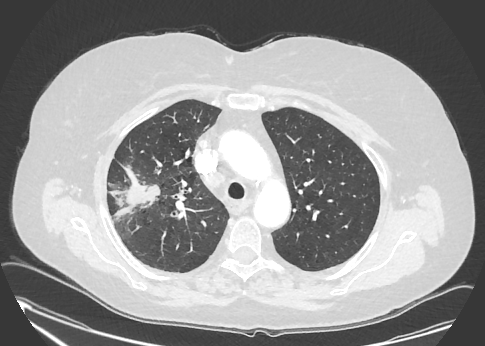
Thoracic CT with intravenous contrast, axial slice, lung window.
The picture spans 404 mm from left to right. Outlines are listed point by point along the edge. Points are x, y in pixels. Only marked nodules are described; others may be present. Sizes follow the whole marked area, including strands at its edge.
FINDINGS: There is a solid mass in the right upper zone, away from the chest wall, measuring about 37 x 28 mm. It is of uniform soft-tissue density and hides the vessels within it. Its edge follows (125, 168) (132, 180) (126, 195) (127, 201) (132, 206) (149, 199) (150, 204) (159, 193) (158, 187) (154, 185) (145, 192) (146, 186) (139, 185) (132, 172).
IMPRESSION: Solid mass in the right upper zone, 37 mm.